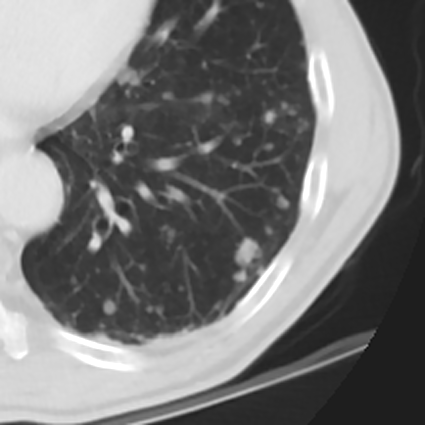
Thoracic CT, series of five enlarged axial images, cranial to caudal, lung window (level -450, width 1500 HU).
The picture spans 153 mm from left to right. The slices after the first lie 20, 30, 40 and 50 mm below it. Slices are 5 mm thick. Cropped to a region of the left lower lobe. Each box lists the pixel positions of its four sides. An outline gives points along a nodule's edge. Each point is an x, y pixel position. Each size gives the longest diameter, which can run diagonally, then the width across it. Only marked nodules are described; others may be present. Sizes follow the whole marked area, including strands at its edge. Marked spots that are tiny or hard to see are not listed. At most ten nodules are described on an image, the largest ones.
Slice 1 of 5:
This slice shows at least eight nodules. (1) Nodule, 6 mm, in the left lung, peripheral, within left=104, top=298, right=118, bottom=314. (2) 6 x 4 mm nodule in the left lung, peripheral, within left=145, top=306, right=164, bottom=314. (3) Cluster of touching nodules or irregular nodule, 17 x 10 mm, in the left lower lobe, within left=231, top=237, right=263, bottom=283. (4) 4 mm nodule in the left lung, within left=264, top=141, right=273, bottom=150. (5) Nodule, 4 mm, in the left lung, within left=266, top=225, right=273, bottom=234. (6) Nodule, 6 mm, in the left lung, within left=264, top=112, right=277, bottom=126. (7) Nodule, 6 mm, in the left lung, within left=274, top=196, right=290, bottom=209. (8) Nodule, 8 x 3 mm, in the left lung, within left=281, top=102, right=299, bottom=117.
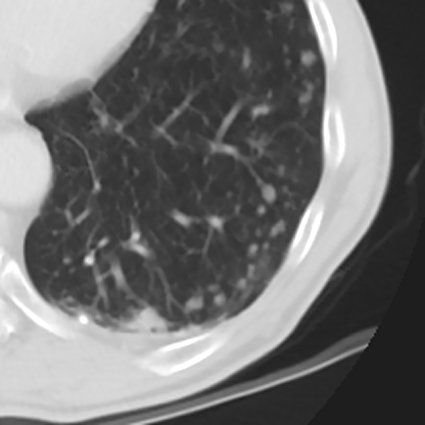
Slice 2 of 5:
At least seven nodules are seen on this slice. (1) Lesion, 18 x 10 mm, in the left lower lobe, within left=124, top=304, right=173, bottom=330. (2) 4 mm nodule in the left lung, close to the pleura, within left=257, top=229, right=263, bottom=237. (3) Cluster of touching nodules or irregular nodule, 7 x 5 mm, in the left lung, within left=257, top=184, right=277, bottom=216. (4) 7 x 4 mm nodule in the left lung, close to the pleura, within left=270, top=220, right=287, bottom=236. (5) 5 mm nodule in the left lung, subpleural, within left=280, top=2, right=293, bottom=15. (6) Nodule, 7 mm, in the left lung, within left=300, top=53, right=316, bottom=69. (7) Nodule, 9 x 5 mm, in the left lung, close to the pleura, within left=300, top=82, right=316, bottom=107.
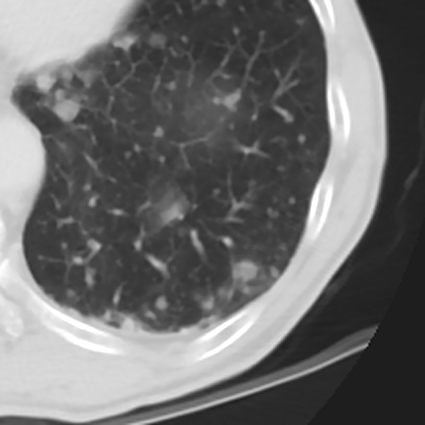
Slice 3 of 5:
This slice shows at least 11 nodules. (1) 9 mm nodule in the left lung, within left=35, top=75, right=56, bottom=97. (2) 13 x 10 mm nodule in the left lung, within left=53, top=90, right=81, bottom=124. (3) 14 x 6 mm irregular nodule or cluster of touching nodules in the left lung, within left=59, top=71, right=96, bottom=86. (4) Nodule, 9 x 4 mm, in the left lung, within left=116, top=37, right=138, bottom=50. (5) 15 x 11 mm irregular nodule or cluster of touching nodules in the left lower lobe, within left=116, top=310, right=156, bottom=336. (6) Nodule, 8 x 6 mm, in the left lung, within left=148, top=35, right=169, bottom=50. (7) 11 x 7 mm nodule in the left lung, within left=161, top=198, right=185, bottom=224. (8) 9 x 6 mm nodule in the left lung, away from the chest wall, within left=220, top=92, right=242, bottom=111. (9) Irregular nodule or cluster of touching nodules, 26 x 13 mm, in the left lower lobe, outline (257, 266) (249, 260) (232, 263) (230, 286) (220, 288) (199, 306) (210, 310) (220, 299) (228, 301) (238, 293) (249, 295) (252, 282) (259, 275). (10) Nodule, 4 mm, in the left lung, within left=269, top=267, right=280, bottom=277.
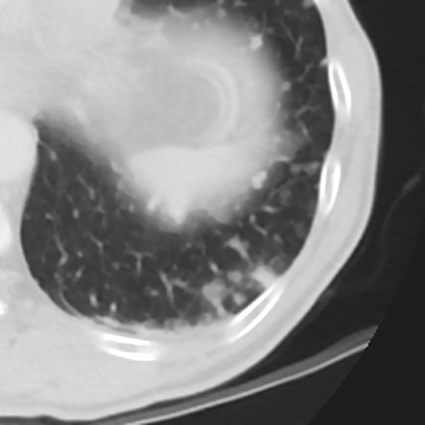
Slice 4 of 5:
This slice shows at least four nodules. (1) 29 x 16 mm cluster of touching nodules or irregular nodule in the left lower lobe, within left=202, top=263, right=278, bottom=316. (2) Nodule, 6 mm, in the left lung, within left=251, top=35, right=263, bottom=50. (3) 8 x 4 mm nodule in the left lung, within left=253, top=170, right=267, bottom=193. (4) 5 mm nodule in the left lung, within left=280, top=80, right=291, bottom=94.
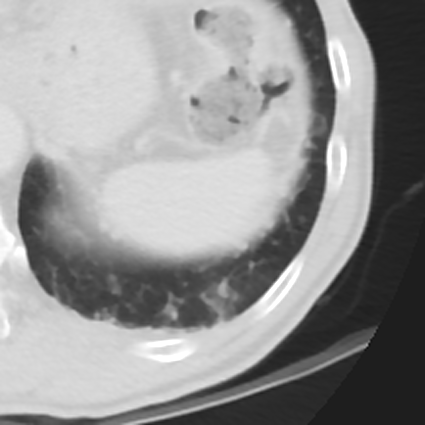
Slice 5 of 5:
Three nodules are seen on this slice. (1) 8 x 4 mm nodule in the left lung, close to the pleura, within left=108, top=274, right=120, bottom=295. (2) Nodule, 9 x 7 mm, in the left lung, within left=163, top=302, right=187, bottom=320. (3) 17 x 15 mm lesion in the left lower lobe, within left=196, top=277, right=240, bottom=320.
Summary: Multiple pulmonary nodules in the left lung.